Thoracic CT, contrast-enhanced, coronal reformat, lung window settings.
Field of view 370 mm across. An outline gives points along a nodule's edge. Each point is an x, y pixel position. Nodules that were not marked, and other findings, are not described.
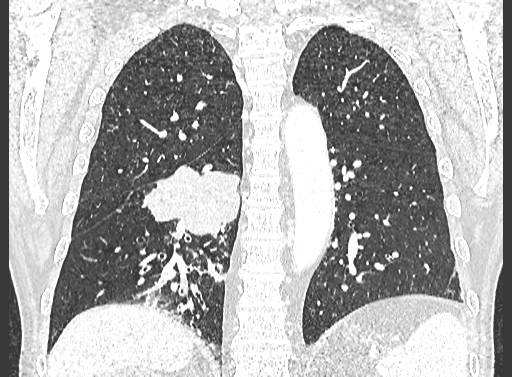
FINDINGS: There is a solid mass in the right mid lung, measuring about 71 by 54 mm. It is of uniform soft-tissue density and hides the vessels within it. Outline: 145,196 155,219 178,219 194,234 219,231 240,207 238,176 213,171 211,164 201,173 183,164.
Conclusion: Solid mass in the mid zone of the right lung, 71 mm.